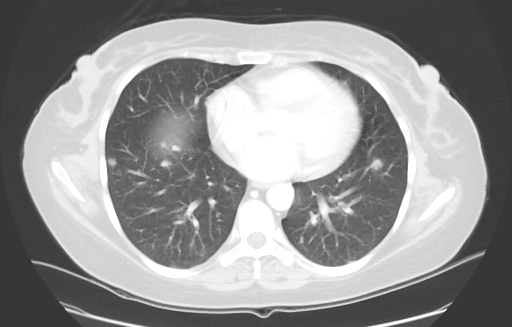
CT of the lungs, contrast-enhanced, axial image, lung window (level -600, width 1500 HU).
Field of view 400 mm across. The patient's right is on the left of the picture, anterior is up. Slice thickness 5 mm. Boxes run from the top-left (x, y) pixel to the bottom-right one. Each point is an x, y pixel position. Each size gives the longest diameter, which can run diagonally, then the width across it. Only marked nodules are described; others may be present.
FINDINGS: There are five pulmonary nodules on this slice. (1) 8 mm nodule in the right basal lung, against the costal pleura, within (107, 158) to (117, 167). (2) Nodule, 5 mm, in the right basal zone, surrounded by aerated lung, at (163, 144). (3) 8 by 6 mm nodule in the basal zone of the right lung, within (160, 161) to (170, 167). (4) Nodule, 7 by 5 mm, in the right basal lung, away from the chest wall, within (173, 146) to (181, 152). (5) Nodule, 12 by 10 mm, in the lower zone of the left lung, surrounded by aerated lung, within (369, 159) to (384, 170).
Impression: Five pulmonary nodules in both lungs, the largest 12 mm on this slice.